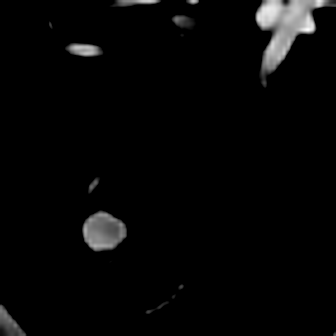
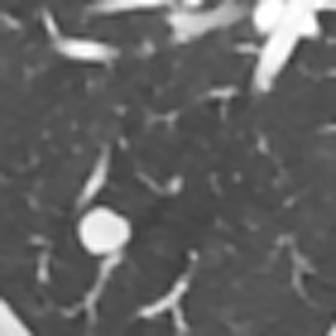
Chest CT, one nodule in several planes.
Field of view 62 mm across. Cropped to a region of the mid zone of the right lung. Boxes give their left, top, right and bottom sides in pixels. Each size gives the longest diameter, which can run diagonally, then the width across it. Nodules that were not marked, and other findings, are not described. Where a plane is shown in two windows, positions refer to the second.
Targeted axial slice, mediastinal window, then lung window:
There is a round solid nodule in the right mid lung, surrounded by aerated lung, measuring about 11 x 10 mm. Its bounding box is left=82, top=206, right=133, bottom=263.
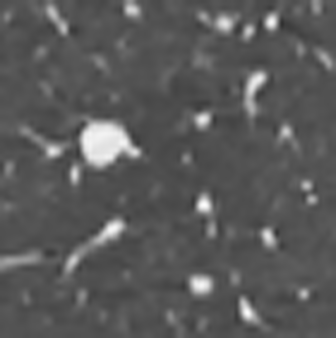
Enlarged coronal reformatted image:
There is a solid nodule in the right mid lung, measuring about 10 x 8 mm. Location on the image: left=82, top=122, right=132, bottom=161.
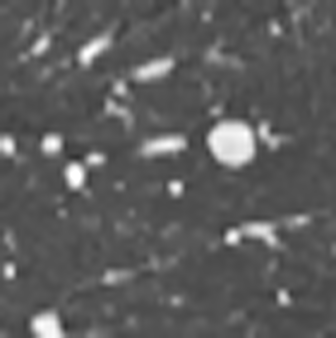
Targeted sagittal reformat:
This plane shows a solid nodule of about 10 x 8 mm in the mid zone of the right lung. It lies within left=209, top=122, right=260, bottom=161.
IMPRESSION: Solid nodule in the right mid zone. It measures 11 x 10 mm on its widest slice and 8 mm from top to bottom, volume about 420 mm³.